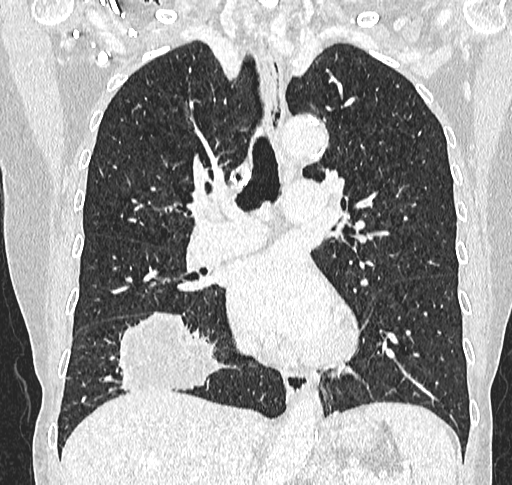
CT of the lungs with intravenous contrast, coronal reformat, lung window (level -500, width 1500 HU).
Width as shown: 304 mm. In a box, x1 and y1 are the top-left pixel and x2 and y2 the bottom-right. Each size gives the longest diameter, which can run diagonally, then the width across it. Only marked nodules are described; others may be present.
Description: This plane shows a solid mass of about 63 x 50 mm in the lower zone of the right lung. It is dense throughout, with no ground-glass part. Location on the image: x1=118 y1=313 x2=215 y2=391.
Summary: Solid mass in the lower zone of the right lung, 63 mm.